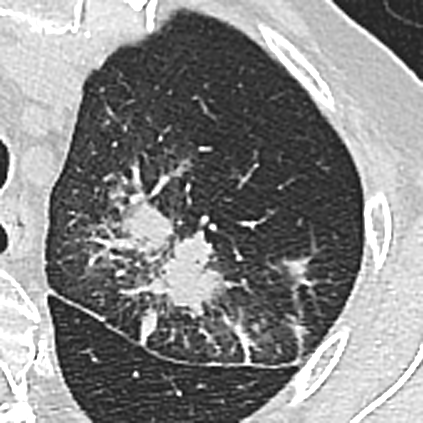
CT of the lungs, eight enlarged axial slices from top to bottom, lung window.
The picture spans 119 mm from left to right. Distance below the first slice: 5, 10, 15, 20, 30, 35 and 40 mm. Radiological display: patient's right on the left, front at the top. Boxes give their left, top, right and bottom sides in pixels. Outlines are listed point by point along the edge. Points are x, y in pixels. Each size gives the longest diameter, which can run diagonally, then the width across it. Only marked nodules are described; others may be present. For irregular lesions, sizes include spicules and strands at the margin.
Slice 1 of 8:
This slice shows a solid mass of about 2.5 x 2.4 cm in its largest part in the lung. On this slice it appears as two separate parts. This slice passes near its upper edge. Its bounding box is left=143, top=234, right=232, bottom=317.
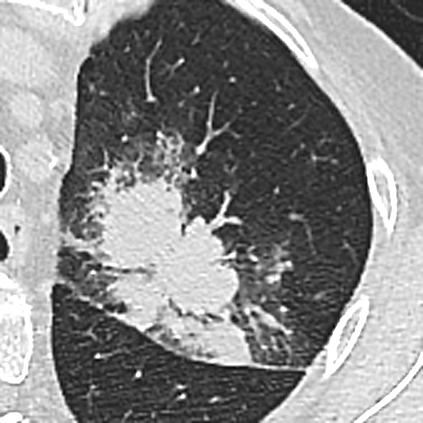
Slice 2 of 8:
An irregular solid mass is seen in the lung; it measures about 6.8 x 3.6 cm on this slice. Its bounding box is left=68, top=168, right=253, bottom=365.
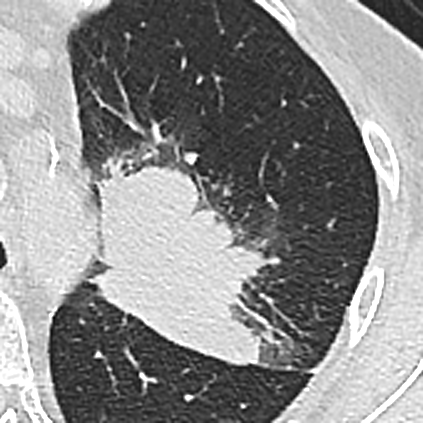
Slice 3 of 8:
There is an irregular solid mass in the lung, measuring about 7.1 x 4.6 cm. It is dense throughout, with no ground-glass part. Location on the image: left=91, top=159, right=278, bottom=362.
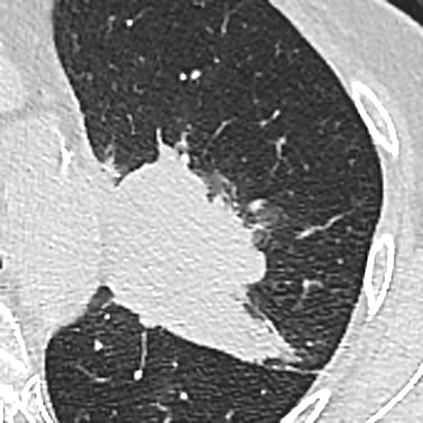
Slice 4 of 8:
There is a lobulated or irregular solid mass in the lung, measuring about 7.3 x 4.7 cm. Its bounding box is left=107, top=131, right=292, bottom=361.
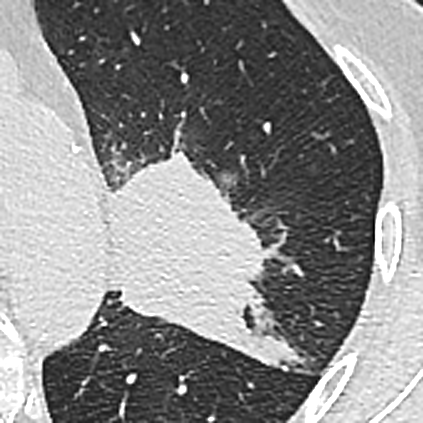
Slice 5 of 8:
Lobulated or irregular solid mass in the lung, about 7.0 x 4.3 cm. Its bounding box is left=112, top=151, right=297, bottom=365.
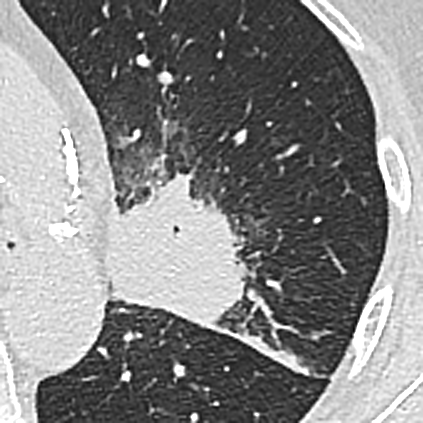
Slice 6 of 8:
A solid mass is seen in the lung; it measures about 7.3 x 4.3 cm on this slice. Its edge follows (112, 206) (115, 300) (310, 374) (259, 336) (213, 326) (238, 288) (251, 309) (260, 297) (233, 247) (245, 237) (192, 199) (195, 168) (157, 178) (121, 216).
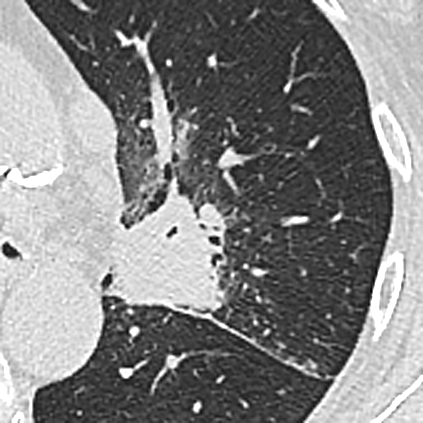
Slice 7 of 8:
Solid mass in the lung, about 4.7 x 3.8 cm. It is larger on the slices above. It lies within left=107, top=177, right=225, bottom=310.
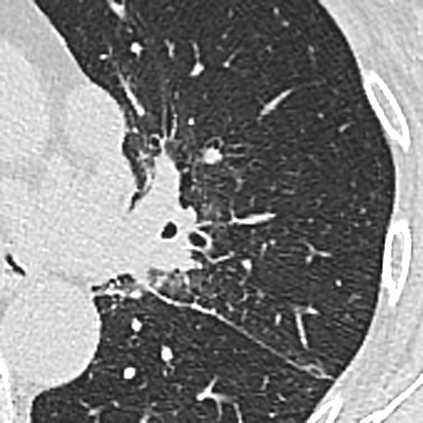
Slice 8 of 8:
A solid mass is seen in the lung; it measures about 2.1 x 1.7 cm on this slice. This slice passes near its lower edge. It lies within left=137, top=208, right=198, bottom=273.
Summary: Solid mass in the lung. It measures 7.3 x 4.7 cm on its widest slice and 44 mm from top to bottom, volume about 53 mL.